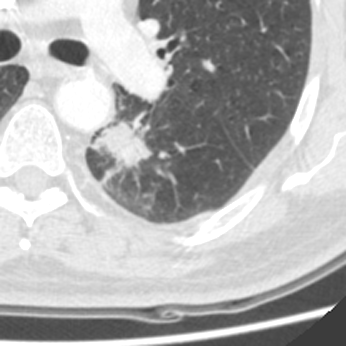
CT of the chest, axial image, magnified, lung window.
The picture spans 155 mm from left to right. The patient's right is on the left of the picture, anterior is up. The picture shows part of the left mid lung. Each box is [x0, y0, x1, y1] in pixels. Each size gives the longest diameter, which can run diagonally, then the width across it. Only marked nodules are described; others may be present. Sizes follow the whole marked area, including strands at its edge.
Description: This slice shows a solid mass of about 2.6 x 1.8 cm in the left mid lung. It is larger on the slices below. Position: [93, 123, 149, 164].